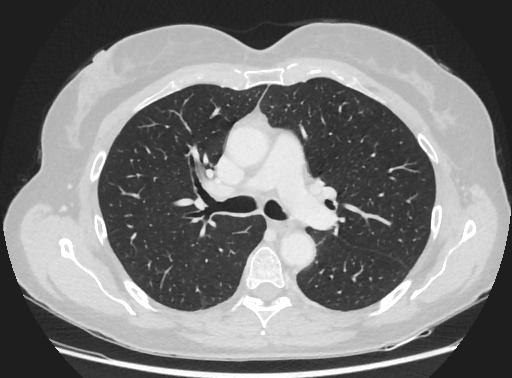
Thoracic CT, contrast-enhanced, five axial slices from top to bottom, lung window (level -450, width 1500 HU).
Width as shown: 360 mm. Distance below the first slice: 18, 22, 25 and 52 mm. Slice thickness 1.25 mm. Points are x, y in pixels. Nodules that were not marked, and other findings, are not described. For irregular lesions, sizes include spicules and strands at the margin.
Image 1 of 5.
No nodule is recorded at this level.
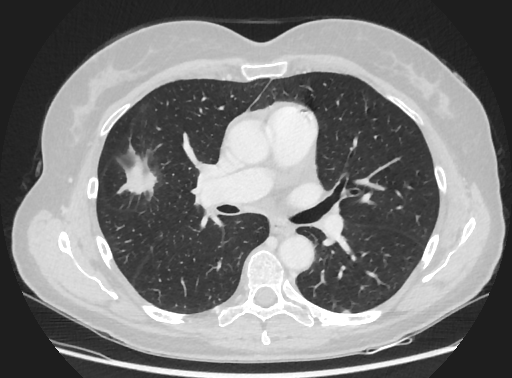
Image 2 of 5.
Irregular solid mass in the right mid lung, about 3.8 x 3.0 cm. Position: (139, 179).
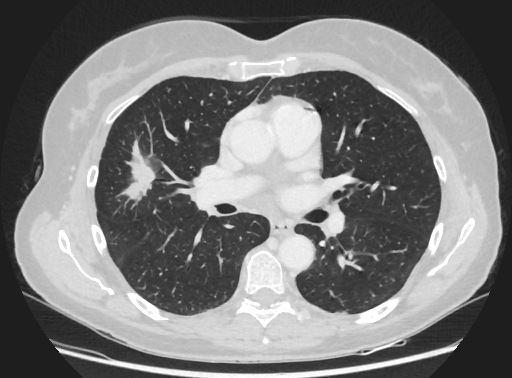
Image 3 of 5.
At this level it is about 4.8 x 2.2 cm. Position: (140, 170).
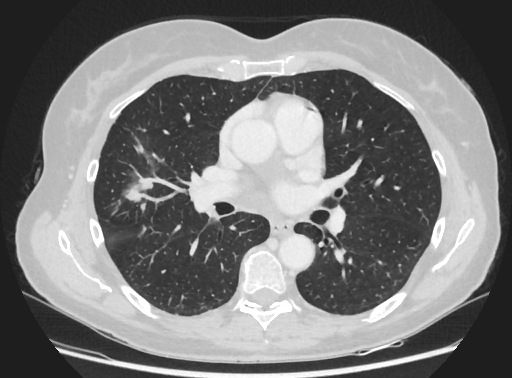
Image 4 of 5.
It measures about 2.7 x 1.4 cm on this slice. It lies at (147, 184).
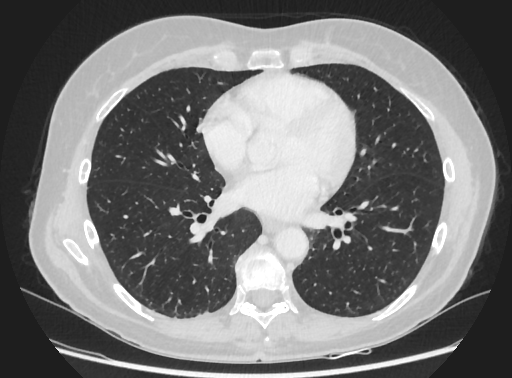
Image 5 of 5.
No marked nodule on this slice.
Impression: Solid mass in the right mid zone, up to 4.8 cm on these images. A lung mass over 3 cm is treated as cancer until proven otherwise and usually needs PET/CT and tissue sampling.